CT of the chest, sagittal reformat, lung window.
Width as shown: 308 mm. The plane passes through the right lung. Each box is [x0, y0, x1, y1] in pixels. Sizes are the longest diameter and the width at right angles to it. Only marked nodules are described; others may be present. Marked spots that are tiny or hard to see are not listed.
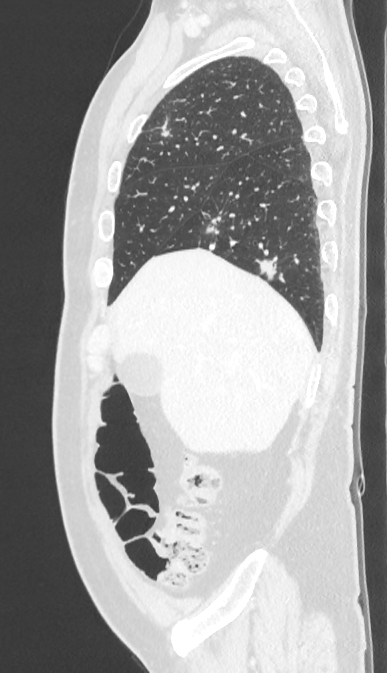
FINDINGS: This plane shows a solid nodule of about 7 by 5 mm in the right lung. It is dense throughout, with no ground-glass part. Its bounding box is [209, 243, 215, 250].
IMPRESSION: Right lung: solid nodule, 7 mm.